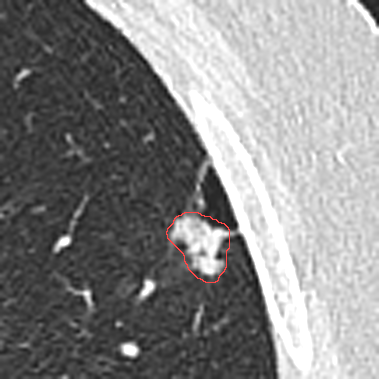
Chest CT, magnified transverse slice, lung window settings.
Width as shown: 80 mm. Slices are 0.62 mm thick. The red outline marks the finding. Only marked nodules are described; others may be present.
This slice shows a solid nodule of about 1.5 x 1.1 cm in the lung.